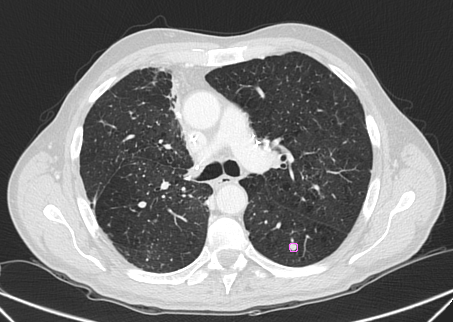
Thoracic CT with intravenous contrast, axial image, lung window.
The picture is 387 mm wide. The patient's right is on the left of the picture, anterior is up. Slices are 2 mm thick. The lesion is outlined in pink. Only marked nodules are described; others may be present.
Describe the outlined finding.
There is a solid nodule in the left lung, posteriorly, measuring about 6 mm.